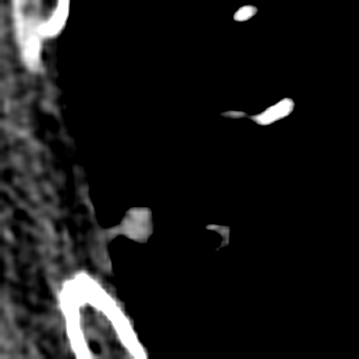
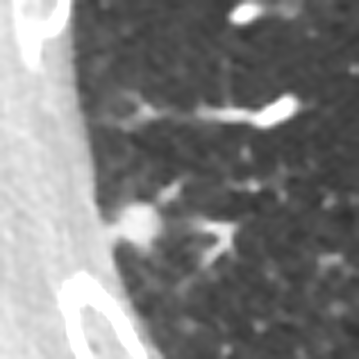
CT of the chest, one nodule in several planes.
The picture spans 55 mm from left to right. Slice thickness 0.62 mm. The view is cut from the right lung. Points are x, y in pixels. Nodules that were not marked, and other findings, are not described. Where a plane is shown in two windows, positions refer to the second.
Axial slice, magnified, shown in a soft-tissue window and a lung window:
There is a solid nodule in the right lung, measuring about 7 mm. It lies at (143, 224).
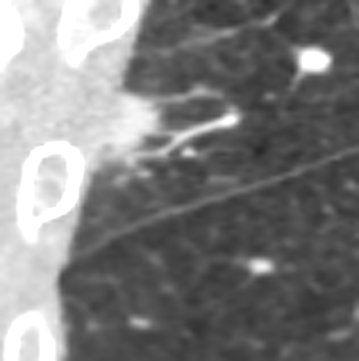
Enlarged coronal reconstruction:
About 10 by 7 mm here. Position: (140, 118).
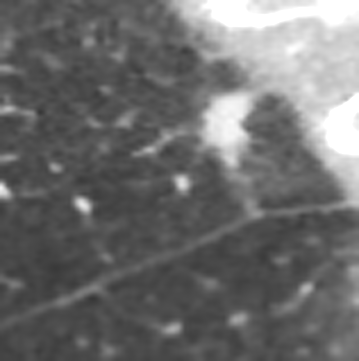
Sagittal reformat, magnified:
About 10 by 8 mm here.
IMPRESSION: Solid nodule in the right lung. It is 7 mm at its widest and spans 9 mm craniocaudally.